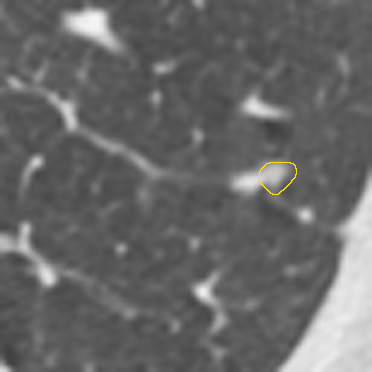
Thoracic CT, enlarged axial slice, lung window.
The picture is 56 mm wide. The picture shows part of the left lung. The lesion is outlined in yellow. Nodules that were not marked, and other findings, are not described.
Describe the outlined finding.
Pulmonary nodule in the left lung, about 5 mm.